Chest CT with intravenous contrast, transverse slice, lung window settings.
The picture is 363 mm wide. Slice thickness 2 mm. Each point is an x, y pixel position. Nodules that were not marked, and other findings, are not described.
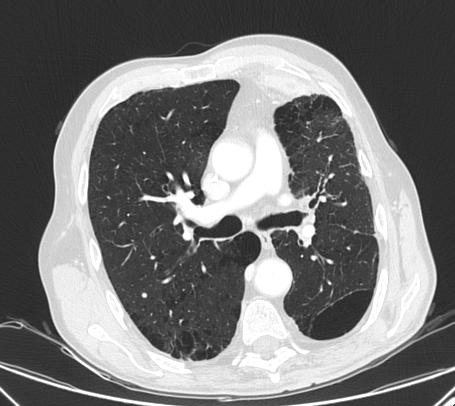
This slice shows a nodule of about 5 mm in the right mid zone, posterior, surrounded by aerated lung. It lies at (144, 295).